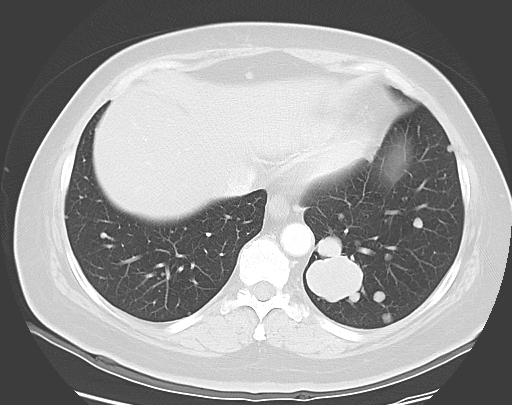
Thoracic CT, seven axial slices from top to bottom, lung window (level -600, width 1600 HU).
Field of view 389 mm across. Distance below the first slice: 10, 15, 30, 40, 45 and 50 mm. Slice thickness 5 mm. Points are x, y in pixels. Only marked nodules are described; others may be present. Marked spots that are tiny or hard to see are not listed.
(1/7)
Ten lesions are seen on this slice. (1) 5 mm nodule in the right lower zone, at (103, 236). (2) Nodule, 3 mm, in the right lower lung, posterior, surrounded by aerated lung, at (158, 278). (3) Nodule, 4 mm, in the right lower zone, posterior, surrounded by aerated lung, at (162, 274). (4) Solid lung mass, 54 x 44 mm, in the lower zone of the left lung, posteriorly, at (334, 279). (5) 7 x 4 mm nodule in the lower zone of the left lung, surrounded by aerated lung, at (342, 216). (6) 11 x 9 mm nodule in the left lower zone, posteriorly, surrounded by aerated lung, at (379, 296). (7) Nodule, 9 mm, in the lower zone of the left lung, posterior, against the costal pleura, at (388, 317). (8) 7 mm nodule in the left lower zone, away from the chest wall, at (389, 257). (9) 8 mm nodule in the left lower zone, away from the chest wall, at (418, 223). (10) 6 mm nodule in the lower zone of the left lung, anteriorly, abutting the pleura, at (450, 149).
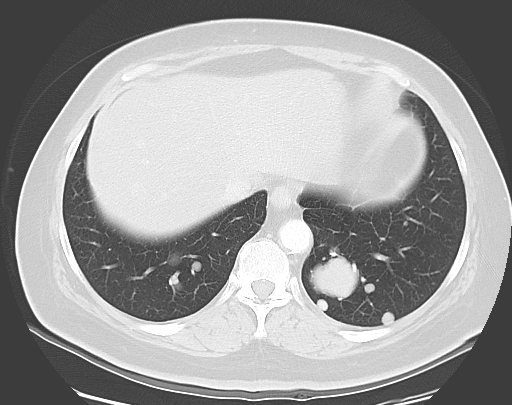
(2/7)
At least four lesions are seen on this slice. (1) Nodule, 9 mm, in the lower zone of the right lung, away from the chest wall, at (197, 267). (2) Solid lung mass, 37 x 30 mm, in the lower zone of the left lung, posteriorly, at (339, 279). (3) 10 x 8 mm nodule in the left lower lung, posteriorly, surrounded by aerated lung, at (370, 288). (4) 9 x 7 mm nodule in the lower zone of the left lung, posteriorly, against the costal pleura, at (387, 317).
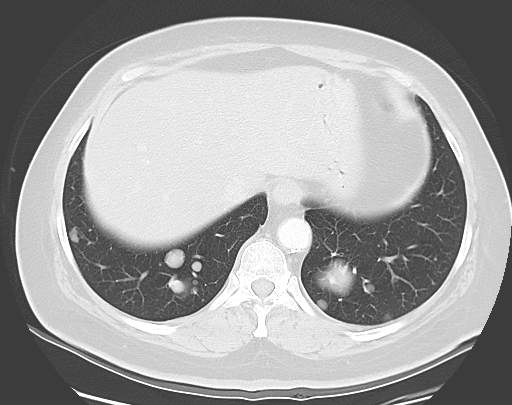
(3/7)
There are six pulmonary nodules on this slice. (1) Nodule, 11 x 7 mm, in the right basal lung, at (73, 234). (2) Nodule, 17 x 15 mm, in the right basal zone, at (175, 258). (3) 12 x 8 mm solid nodule in the right basal zone, posteriorly, at (178, 287). (4) 8 mm nodule in the lower zone of the right lung, surrounded by aerated lung, at (196, 266). (5) 29 x 26 mm solid nodule in the left lower zone, posteriorly, at (337, 276). (6) 7 x 5 mm nodule in the lower zone of the left lung, posteriorly, at (370, 288).
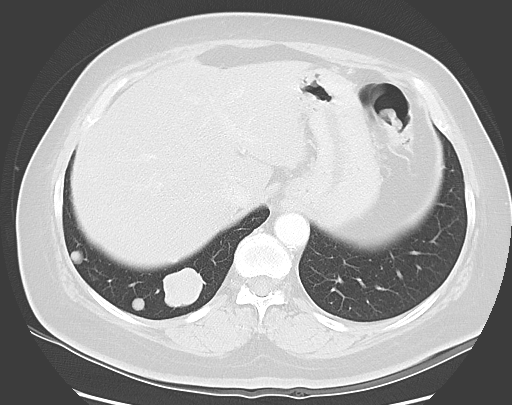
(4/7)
There are three pulmonary lesions on this slice. (1) 12 x 12 mm nodule in the basal zone of the right lung, against the costal pleura, at (77, 256). (2) 12 x 10 mm nodule in the right basal lung, posterior, peripheral, at (138, 304). (3) Solid lung mass, 34 x 30 mm, in the basal zone of the right lung, posterior, close to the pleura, at (182, 289).
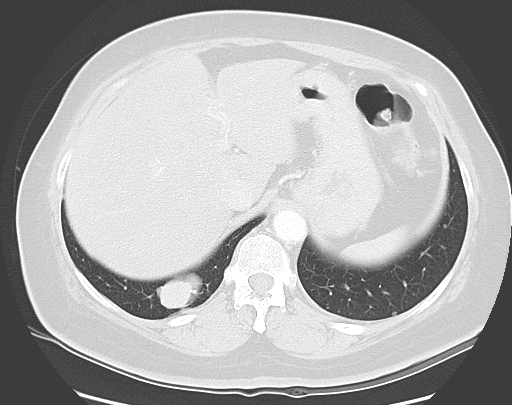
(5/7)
This slice shows three pulmonary lesions. (1) 38 x 24 mm solid lung mass in the right basal zone, posterior, close to the pleura, at (182, 292). (2) 4 mm nodule in the basal zone of the left lung, posterior, abutting the pleura, at (394, 312). (3) 4 mm nodule in the left basal zone, at (445, 225).
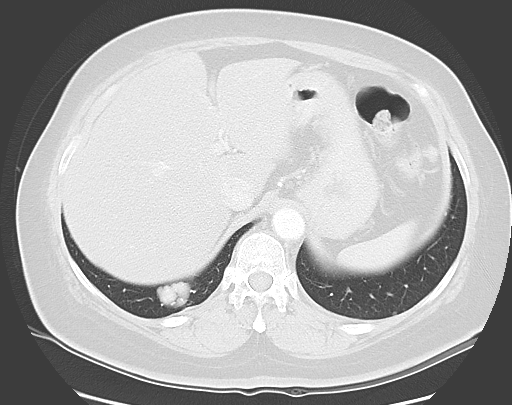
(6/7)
This slice shows a solid nodule of about 25 x 21 mm in the right basal zone, posterior. Location on the image: (175, 295).
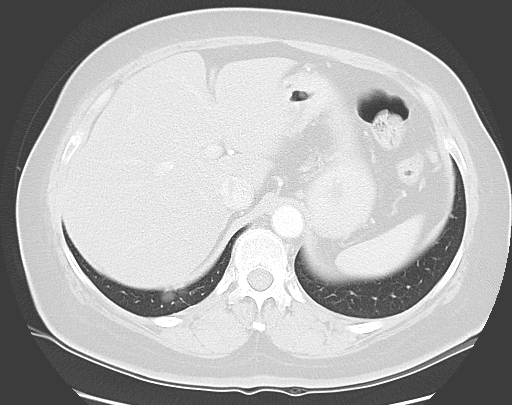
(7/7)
This slice shows a solid nodule of about 12 x 8 mm in the basal zone of the right lung, posterior. Position: (167, 297).
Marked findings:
Multiple pulmonary lesions in both lungs.